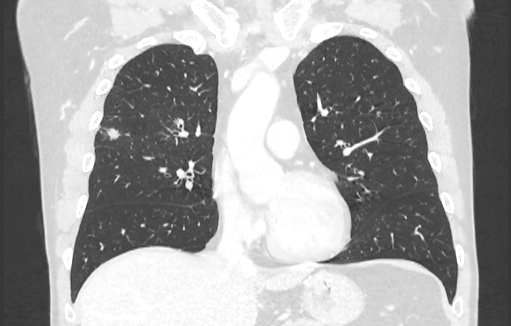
Thoracic CT with intravenous contrast, coronal reformatted image, lung window (level -600, width 1500 HU).
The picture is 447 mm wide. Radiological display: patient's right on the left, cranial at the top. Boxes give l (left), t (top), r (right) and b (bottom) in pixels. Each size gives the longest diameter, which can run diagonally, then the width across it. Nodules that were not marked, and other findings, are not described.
On this image: Solid nodule in the right lung, about 8 mm. Location on the image: l=109, t=130, r=117, b=139.